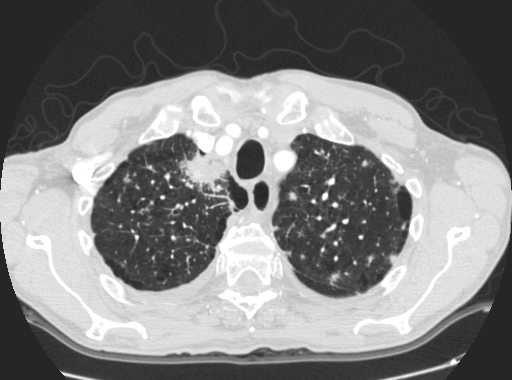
CT of the lungs, transverse slice, lung window (level -500, width 1500 HU).
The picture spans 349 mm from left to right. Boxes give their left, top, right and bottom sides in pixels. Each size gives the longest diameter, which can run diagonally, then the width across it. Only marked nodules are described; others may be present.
On this image: Solid lung nodule in the left upper lung, posteriorly, about 0.6 x 0.4 cm. Its bounding box is left=331, top=274, right=338, bottom=282.